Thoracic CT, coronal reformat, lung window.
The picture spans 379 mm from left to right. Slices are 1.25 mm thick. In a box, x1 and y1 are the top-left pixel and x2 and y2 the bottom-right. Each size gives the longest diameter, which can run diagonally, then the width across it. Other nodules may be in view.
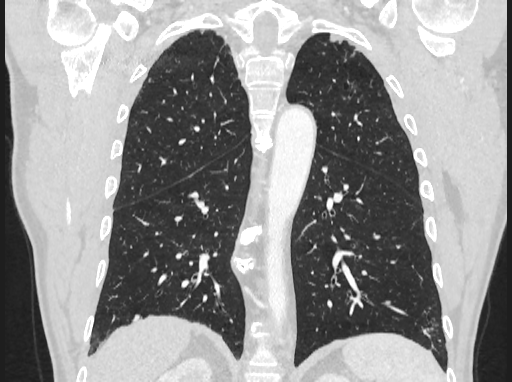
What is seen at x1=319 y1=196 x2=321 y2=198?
Nodule in the left mid lung, about 0.2 x 0.2 cm.